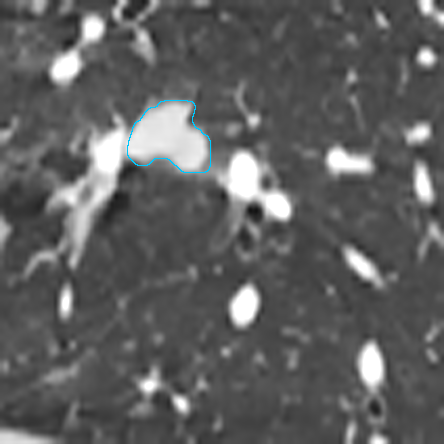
CT of the lungs, targeted sagittal reformatted image, lung window settings.
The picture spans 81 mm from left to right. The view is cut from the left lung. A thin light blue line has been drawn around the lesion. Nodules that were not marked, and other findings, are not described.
This plane shows a solid lung nodule of about 1.5 x 1.5 cm in the left lung. It is dense throughout, with no ground-glass part.